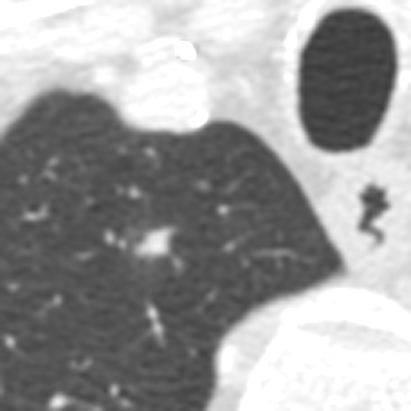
CT of the chest, three enlarged axial slices from top to bottom, lung window (level -600, width 1600 HU).
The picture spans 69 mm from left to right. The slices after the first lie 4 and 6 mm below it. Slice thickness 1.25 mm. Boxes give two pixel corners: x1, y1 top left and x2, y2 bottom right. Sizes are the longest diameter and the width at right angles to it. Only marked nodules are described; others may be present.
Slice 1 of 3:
A solid nodule is seen in the lung; it measures about 5 mm on this slice. Position: x1=142 y1=234 x2=168 y2=255.
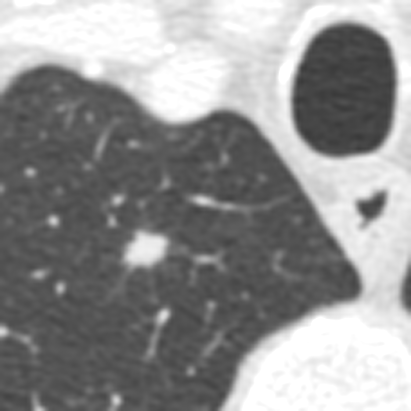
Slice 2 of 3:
It measures about 7 by 5 mm on this slice. It lies within x1=130 y1=234 x2=165 y2=266.
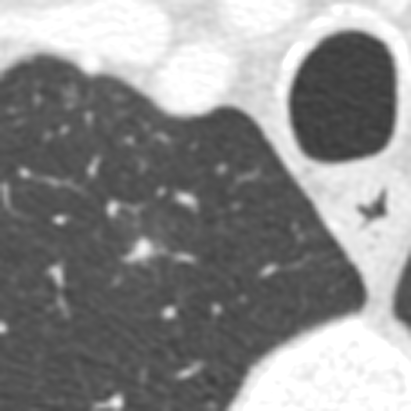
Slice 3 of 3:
It measures about 3 mm on this slice. Position: x1=137 y1=242 x2=150 y2=259.
Impression: Solid nodule in the lung, up to 7 mm on these images.